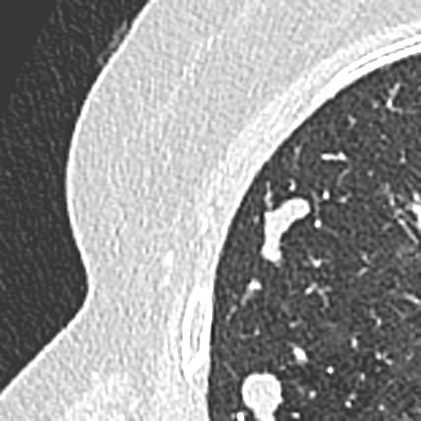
Thoracic CT, targeted transverse slice, lung window settings.
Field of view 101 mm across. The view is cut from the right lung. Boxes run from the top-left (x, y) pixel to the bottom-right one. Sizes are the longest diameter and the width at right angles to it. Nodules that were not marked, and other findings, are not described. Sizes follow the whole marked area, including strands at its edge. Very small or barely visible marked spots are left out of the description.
This slice shows a cluster of touching nodules or irregular nodule of about 18 by 9 mm in the right lung, peripheral. It is dense throughout, with no ground-glass part. Position: (262, 197) to (311, 263).